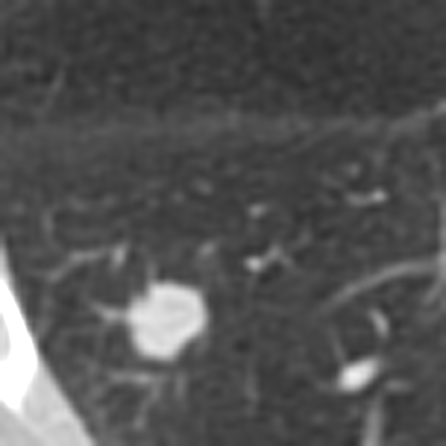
CT of the lungs, magnified axial image, lung window settings.
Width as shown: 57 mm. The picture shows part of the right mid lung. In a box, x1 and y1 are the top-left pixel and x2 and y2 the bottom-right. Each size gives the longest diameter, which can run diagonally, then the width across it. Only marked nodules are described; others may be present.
- Findings: Solid nodule in the right mid lung, close to the pleura, about 10 x 9 mm.
- Position: Its bounding box is x1=129 y1=288 x2=204 y2=363.
- Impression: Right mid zone: solid nodule, 10 mm.